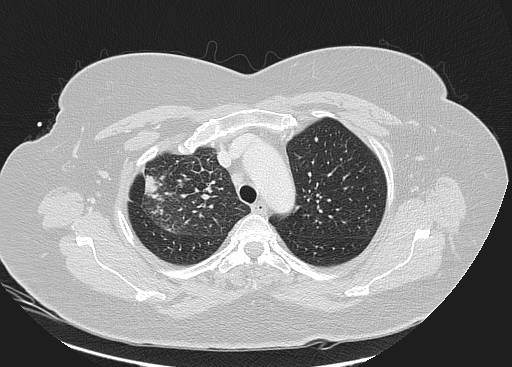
Thoracic CT with intravenous contrast, six axial slices from top to bottom, lung window (level -450, width 1500 HU).
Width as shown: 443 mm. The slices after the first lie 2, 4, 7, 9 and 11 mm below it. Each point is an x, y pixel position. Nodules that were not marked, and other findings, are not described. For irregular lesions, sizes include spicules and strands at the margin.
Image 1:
At least two nodules are seen on this slice. (1) Irregular nodule or cluster of touching nodules, 2.7 x 2.3 cm, in the right lung, at (153, 184). (2) Nodule, 0.5 x 0.4 cm, in the upper zone of the left lung, anteriorly, at (316, 139).
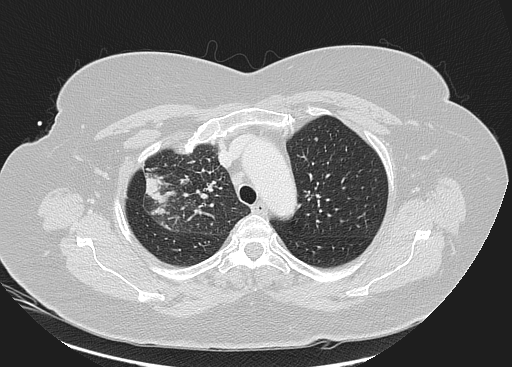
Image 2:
This slice shows at least two lesions. (1) Irregular mass or group of merging nodules, 4.5 x 2.8 cm, in the right lung, at (153, 184). (2) 0.5 x 0.4 cm nodule in the left upper lung, anterior, at (316, 139).
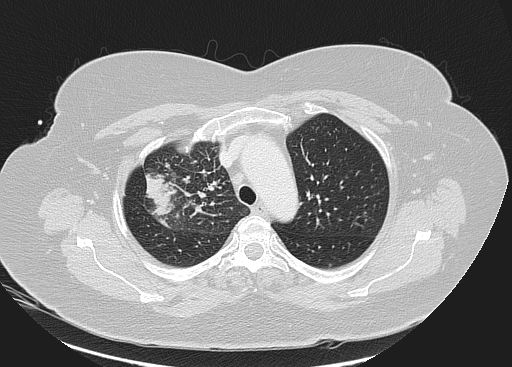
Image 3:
This slice shows at least two lesions. (1) Irregular mass or group of merging nodules, 5.1 x 2.8 cm, in the right lung, at (161, 193). (2) Nodule, 0.5 x 0.4 cm, in the left upper zone, posterior, abutting the pleura, at (330, 265).
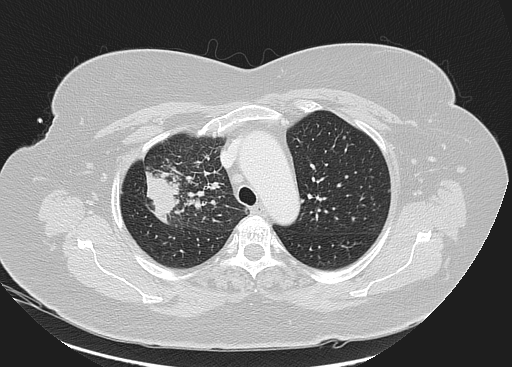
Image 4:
At least two lesions are seen on this slice. (1) Irregular mass or group of merging nodules, 5.1 x 3.2 cm, in the right lung, at (163, 194). (2) Nodule, 0.4 x 0.2 cm, in the left upper lung, anteriorly, at (344, 137).
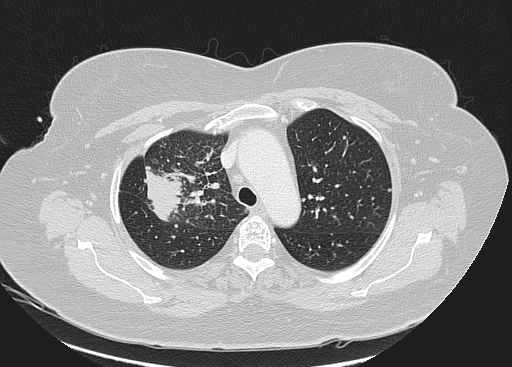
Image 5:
This slice shows three pulmonary lesions. (1) Solid mass, 5.1 x 3.3 cm, in the right lung, at (166, 195). (2) 0.6 x 0.4 cm nodule in the left upper lung, anterior, at (345, 137). (3) 0.4 x 0.4 cm nodule in the left upper zone, abutting the pleura, at (389, 190).
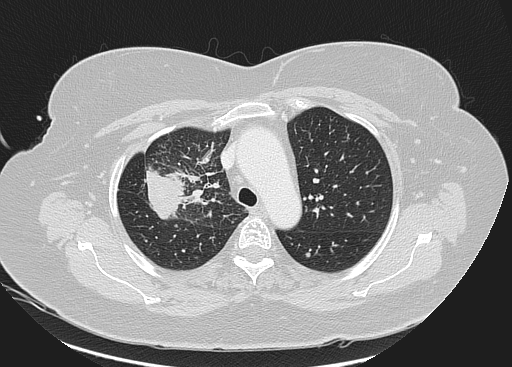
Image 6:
This slice shows three pulmonary lesions. (1) 5.1 x 4.0 cm solid mass in the right lung, at (165, 192). (2) 0.3 x 0.3 cm nodule in the right upper zone, at (232, 222). (3) Nodule, 0.6 x 0.5 cm, in the left upper lung, posteriorly, subpleural, at (308, 255).
Conclusion: Multiple pulmonary lesions in both lungs.